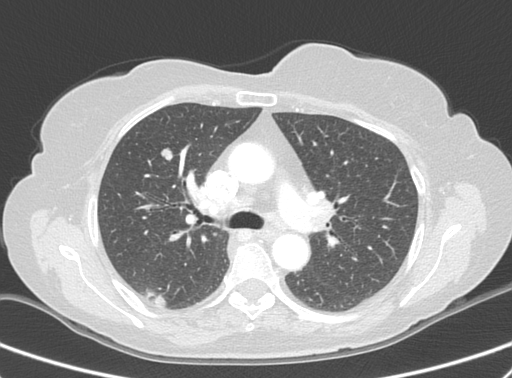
Chest CT, contrast-enhanced, transverse slice, lung window.
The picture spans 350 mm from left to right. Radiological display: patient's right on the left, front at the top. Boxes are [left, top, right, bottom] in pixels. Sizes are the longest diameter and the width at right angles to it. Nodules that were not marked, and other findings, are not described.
- Findings: There are two pulmonary nodules on this slice. (1) 18 x 10 mm solid lung nodule in the right lung, posterior, abutting the pleura, within [144, 290, 166, 306]. (2) 10 x 7 mm solid lung nodule in the right lung, anterior, away from the chest wall, within [162, 148, 173, 160].
- Impression: Multiple pulmonary nodules in the right lung, up to 18 mm here.